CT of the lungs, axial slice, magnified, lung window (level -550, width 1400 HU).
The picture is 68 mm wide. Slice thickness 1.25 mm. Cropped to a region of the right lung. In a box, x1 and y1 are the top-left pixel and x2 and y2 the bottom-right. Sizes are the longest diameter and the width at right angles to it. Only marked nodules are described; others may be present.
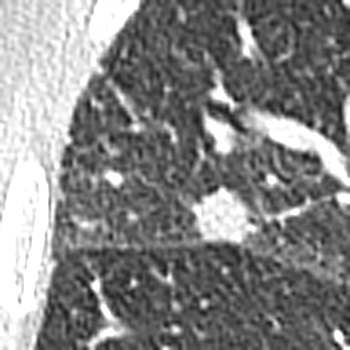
Findings: There is a solid nodule in the right lung, away from the chest wall, measuring about 1.2 x 1.0 cm. It is dense throughout, with no ground-glass part. Position: x1=195 y1=190 x2=249 y2=243.